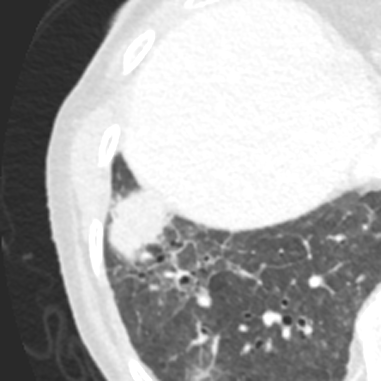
Thoracic CT, series of seven magnified axial images, cranial to caudal, lung window.
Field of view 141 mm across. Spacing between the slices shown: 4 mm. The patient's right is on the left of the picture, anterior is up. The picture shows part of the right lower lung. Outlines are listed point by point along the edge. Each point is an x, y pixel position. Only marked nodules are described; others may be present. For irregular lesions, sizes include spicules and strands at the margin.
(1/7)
There is a solid lesion in the lower zone of the right lung, measuring about 28 by 21 mm. Its edge follows 159,191 146,189 118,203 112,214 110,242 131,260 145,246 158,243 162,229 170,219 169,212 175,210.
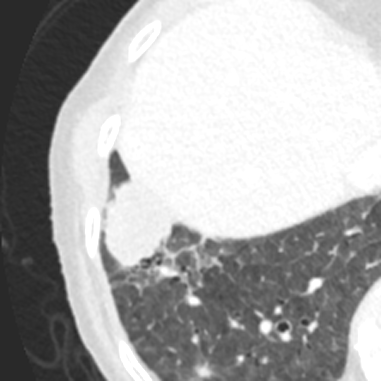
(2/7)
Solid lesion in the right lower lung, about 34 by 28 mm. Its outline runs through 134,177 130,183 117,189 115,199 106,204 106,243 114,259 123,267 135,267 143,260 153,257 169,237 171,230 181,221 175,212.
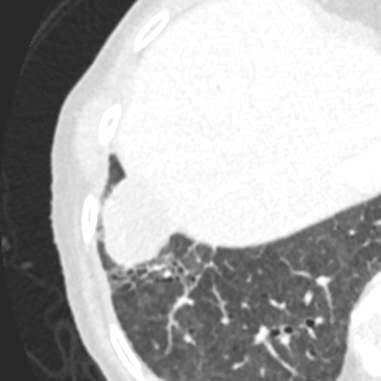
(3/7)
A solid lesion is seen in the right lower lung; it measures about 34 by 29 mm on this slice. Its edge follows 126,178 113,188 105,203 103,230 108,256 127,270 131,270 157,258 164,247 181,232 181,225 167,203 155,191 137,179.
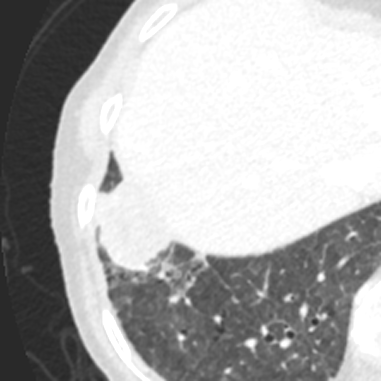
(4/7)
This slice shows a solid lesion of about 37 by 29 mm in the right lower lung. It is of uniform soft-tissue density and hides the vessels within it. Its outline runs through 128,175 106,196 98,194 96,200 96,227 100,235 98,242 115,265 138,272 148,272 149,262 157,258 176,238 170,226 147,202.
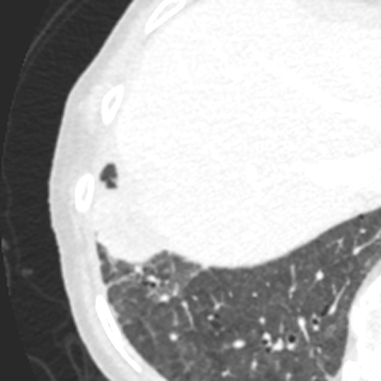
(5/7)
There is a solid lesion in the right lower zone, measuring about 36 by 26 mm. Its outline runs through 124,168 118,186 114,190 100,182 96,186 94,231 97,242 114,260 141,265 165,253 167,246 163,236 145,213 141,201 142,185 127,168.
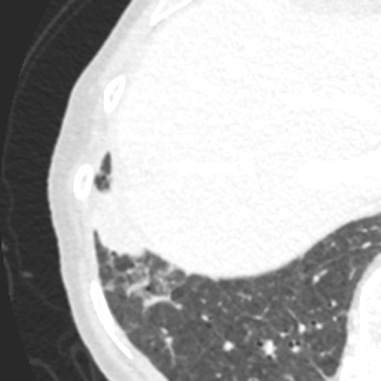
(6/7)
There is a solid lesion in the right lower zone, measuring about 41 by 18 mm. Its edge follows 116,149 112,153 111,188 104,191 93,186 93,227 103,246 112,253 141,257 146,253 147,247 129,208 121,157.
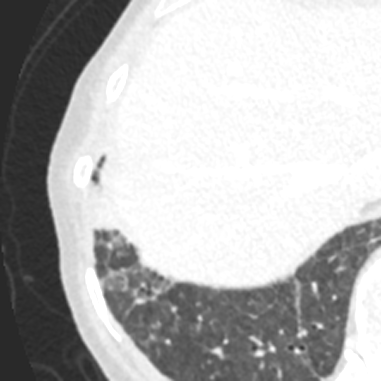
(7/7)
A solid lesion is seen in the right lower lung; it measures about 20 by 11 mm on this slice. This slice passes near its lower edge. Its outline runs through 91,184 88,192 91,227 118,229 102,189.
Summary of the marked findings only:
Solid lesion in the lower zone of the right lung, up to 41 mm on these images.